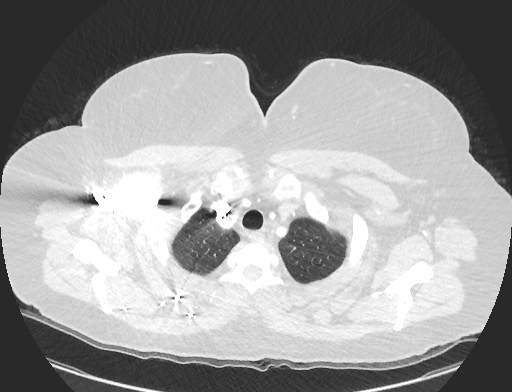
CT of the lungs with intravenous contrast, series of five axial images, cranial to caudal, lung window (level -550, width 1400 HU).
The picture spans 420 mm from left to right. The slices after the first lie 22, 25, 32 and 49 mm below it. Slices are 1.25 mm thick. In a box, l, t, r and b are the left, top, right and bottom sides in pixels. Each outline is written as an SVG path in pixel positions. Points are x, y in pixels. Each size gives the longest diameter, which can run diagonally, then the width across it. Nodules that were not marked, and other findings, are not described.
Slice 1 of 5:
No marked nodule on this slice.
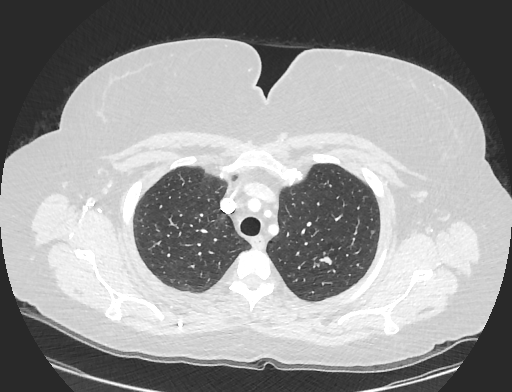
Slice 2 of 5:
There is a solid nodule in the left upper zone, measuring about 8 by 6 mm. Location on the image: l=324, t=257, r=331, b=264.
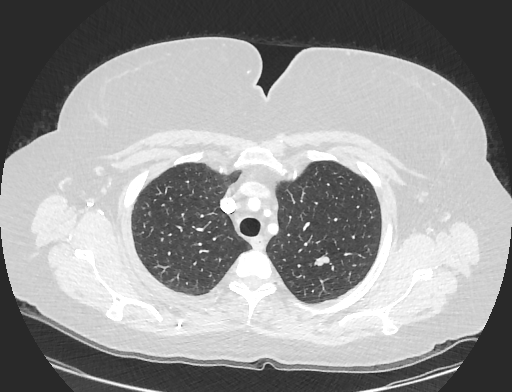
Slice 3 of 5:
The nodule measures about 13 by 7 mm here. Its outline runs through M329 258L322 257L315 264L317 266H321L324 263H327Z.
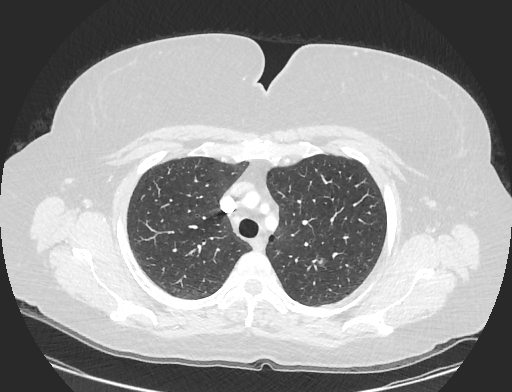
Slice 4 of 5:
At this level it is about 5 mm. Location on the image: (321, 261).
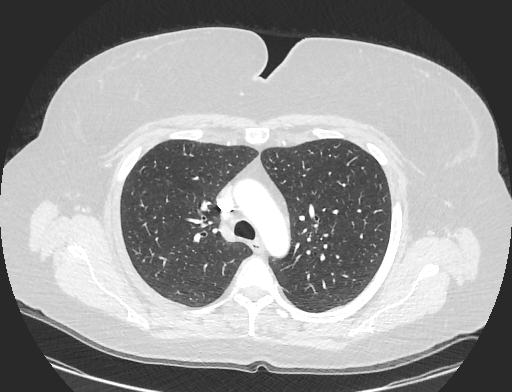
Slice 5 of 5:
No nodule is marked on this slice.
Summary: Solid nodule in the left upper zone, up to 13 mm on these images.